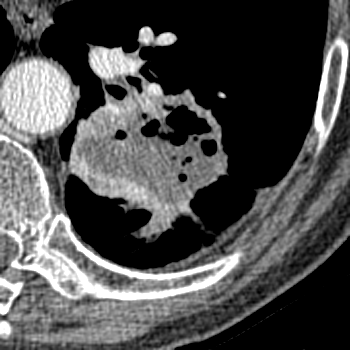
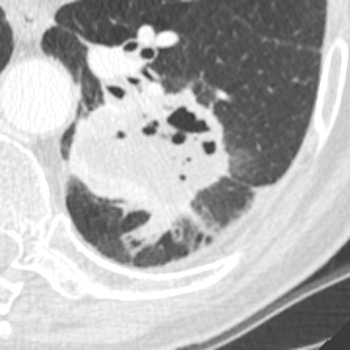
Chest CT, magnified axial image, shown in a soft-tissue window and a lung window.
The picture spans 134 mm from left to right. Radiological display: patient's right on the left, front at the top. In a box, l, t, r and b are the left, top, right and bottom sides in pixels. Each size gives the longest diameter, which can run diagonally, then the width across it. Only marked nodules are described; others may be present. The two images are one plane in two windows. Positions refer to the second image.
- Findings: There is a cavitating mass in the lung, measuring about 6.8 x 6.1 cm.
- Appearance: It contains an air-filled cavity.
- Position: It lies within l=72, t=82, r=230, b=256.
- Impression: Cavitating mass in the lung, 6.8 cm.